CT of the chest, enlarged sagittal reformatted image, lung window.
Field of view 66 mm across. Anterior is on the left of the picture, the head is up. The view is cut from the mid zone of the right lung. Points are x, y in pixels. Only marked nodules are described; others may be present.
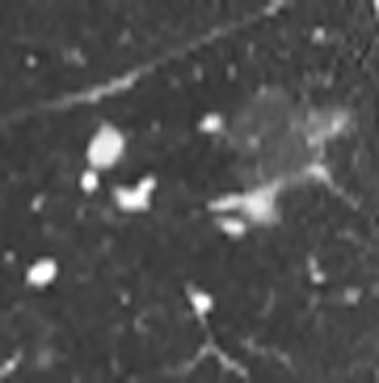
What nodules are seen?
This plane shows two pulmonary nodules. (1) Solid pulmonary nodule, 8 x 6 mm, in the mid zone of the right lung, at (106, 145). (2) 7 mm pulmonary nodule in the right lung, at (265, 207).